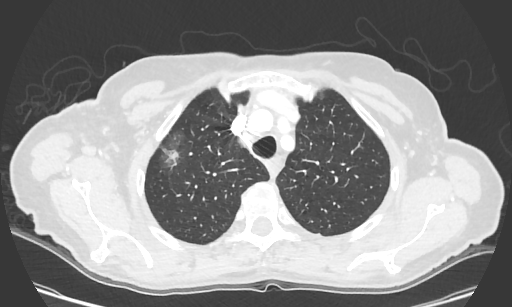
CT of the chest with intravenous contrast, an overview slice, then enlarged views.
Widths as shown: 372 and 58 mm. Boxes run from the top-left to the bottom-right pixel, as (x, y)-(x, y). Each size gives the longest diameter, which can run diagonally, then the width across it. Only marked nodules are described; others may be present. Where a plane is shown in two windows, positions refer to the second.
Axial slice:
Pulmonary nodule in the right upper lung, about 0.6 x 0.5 cm. Its bounding box is (170, 152)-(178, 158).
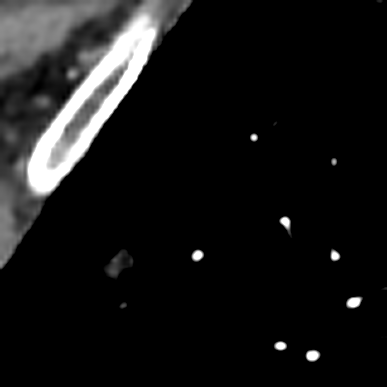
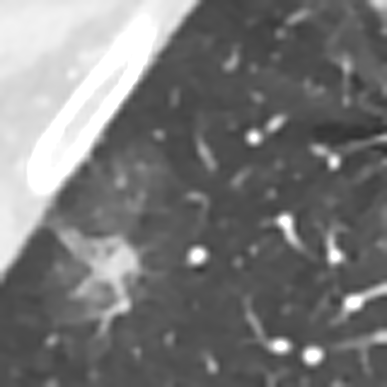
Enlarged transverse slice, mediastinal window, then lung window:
Pulmonary nodule in the upper zone of the right lung, about 0.6 x 0.5 cm. Its bounding box is (98, 248)-(139, 280).
Conclusion: Pulmonary nodule in the right upper zone, up to 0.6 cm on these images.